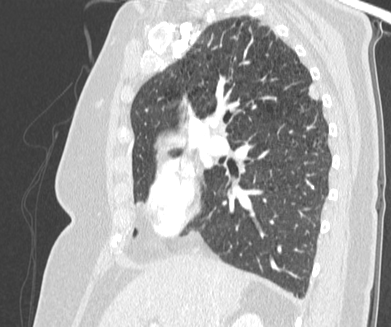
Chest CT, sagittal reformat, lung window.
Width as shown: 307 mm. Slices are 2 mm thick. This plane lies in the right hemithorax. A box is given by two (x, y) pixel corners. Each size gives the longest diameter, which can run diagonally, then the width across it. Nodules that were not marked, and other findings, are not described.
Findings: There is a solid nodule in the upper zone of the right lung, posteriorly, measuring about 14 by 8 mm. It is dense throughout, with no ground-glass part. Position: (309, 84)-(320, 100).
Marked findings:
Solid nodule in the upper zone of the right lung, 14 mm.